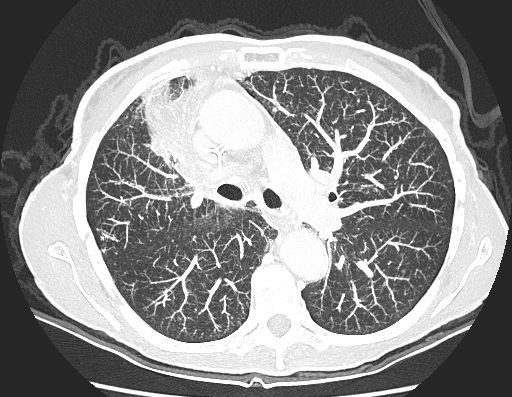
CT of the chest, contrast-enhanced, axial MIP over 9 mm, lung window (level -500, width 1500 HU).
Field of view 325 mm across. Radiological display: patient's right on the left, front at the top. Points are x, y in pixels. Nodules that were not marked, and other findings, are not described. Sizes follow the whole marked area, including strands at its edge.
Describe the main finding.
Lobulated or irregular solid mass in the right lung, anterior, about 80 by 55 mm.
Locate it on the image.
Position: (170, 122).